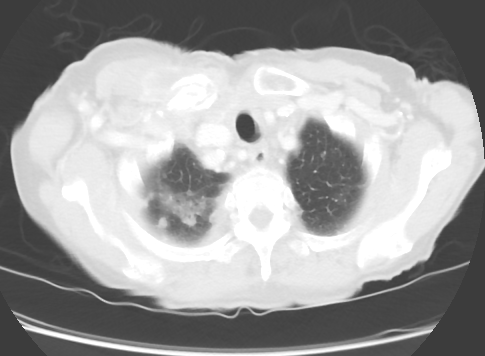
CT of the lungs with intravenous contrast, transverse slice, lung window settings.
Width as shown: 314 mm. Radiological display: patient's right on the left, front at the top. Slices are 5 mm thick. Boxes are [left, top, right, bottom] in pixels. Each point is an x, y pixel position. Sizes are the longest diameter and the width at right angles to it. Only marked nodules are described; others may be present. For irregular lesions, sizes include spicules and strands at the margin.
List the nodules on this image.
At least three lesions are seen on this slice. (1) 8 by 6 mm lung nodule in the apical zone of the right lung, posterior, in contact with the chest wall pleura, within [158, 216, 167, 227]. (2) Irregular mass or group of merging nodules, 39 by 29 mm, in the apical zone of the right lung, within [149, 174, 205, 226]. (3) 4 mm lung nodule in the apical zone of the left lung, at (323, 155).